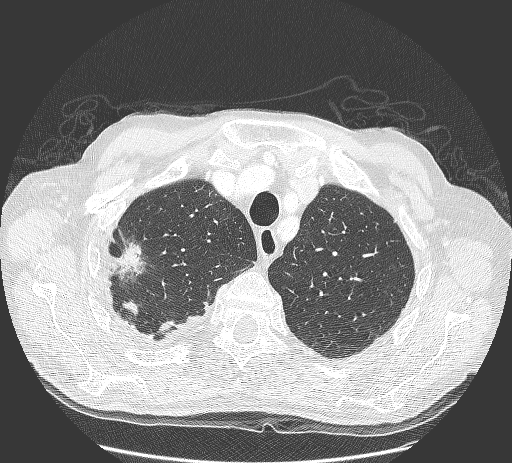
CT of the chest, contrast-enhanced, axial image, lung window settings.
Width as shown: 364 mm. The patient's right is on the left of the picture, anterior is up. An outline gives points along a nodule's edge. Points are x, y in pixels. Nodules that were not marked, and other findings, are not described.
{"findings": "Pulmonary nodule in the right upper lung, peripheral, about 2.6 x 1.9 cm.", "position": "Its outline runs through 138,246 128,246 119,258 119,276 121,278 125,277 128,274 137,274 142,270 144,261 139,257 141,250.", "impression": "2.6 cm pulmonary nodule in the right upper lung."}